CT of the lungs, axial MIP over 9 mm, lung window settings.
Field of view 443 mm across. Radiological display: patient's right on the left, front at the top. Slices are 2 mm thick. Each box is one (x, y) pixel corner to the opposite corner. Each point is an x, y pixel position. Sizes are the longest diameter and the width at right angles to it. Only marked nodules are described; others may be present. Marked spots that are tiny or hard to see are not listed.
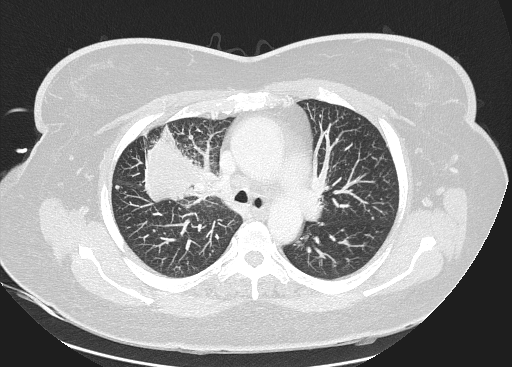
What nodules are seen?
At least four lesions are seen on this projection. (1) Nodule, 5 mm, in the right lung, at (117, 187). (2) 69 x 58 mm solid mass in the right lung, within (145, 128) to (214, 204). (3) Nodule, 5 mm, in the right lung, anterior, at (191, 137). (4) Nodule, 6 mm, in the left lung, posterior, at (347, 242).